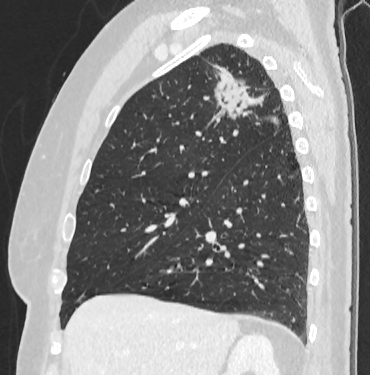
Thoracic CT, sagittal reformat, lung window settings.
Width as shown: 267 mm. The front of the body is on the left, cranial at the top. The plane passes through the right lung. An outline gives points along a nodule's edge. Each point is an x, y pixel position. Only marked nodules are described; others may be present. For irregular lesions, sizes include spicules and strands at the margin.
FINDINGS: Solid mass in the right upper lung, about 39 by 32 mm. Its edge follows (221, 67) (214, 93) (221, 105) (219, 115) (227, 111) (229, 117) (236, 117) (266, 97) (266, 93) (248, 93) (246, 81) (236, 81) (227, 67).